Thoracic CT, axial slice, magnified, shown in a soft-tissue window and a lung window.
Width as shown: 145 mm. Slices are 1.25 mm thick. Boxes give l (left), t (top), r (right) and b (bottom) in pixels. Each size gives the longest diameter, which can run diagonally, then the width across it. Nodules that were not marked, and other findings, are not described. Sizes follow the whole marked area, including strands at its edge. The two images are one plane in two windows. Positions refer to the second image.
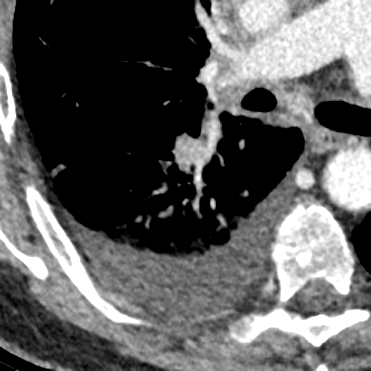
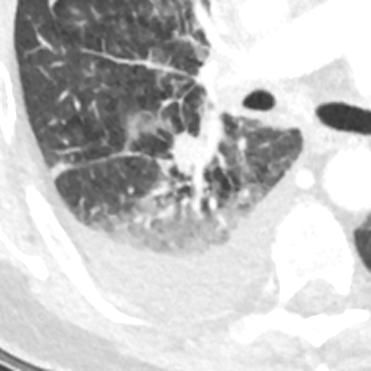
{"findings": "This slice shows a solid lesion of about 3.0 x 2.0 cm in the lung.", "appearance": "It is dense throughout, with no ground-glass part. It is of soft-tissue attenuation, about 90 HU.", "position": "Its bounding box is l=171, t=108, r=224, b=183.", "impression": "3.0 cm solid lesion in the lung."}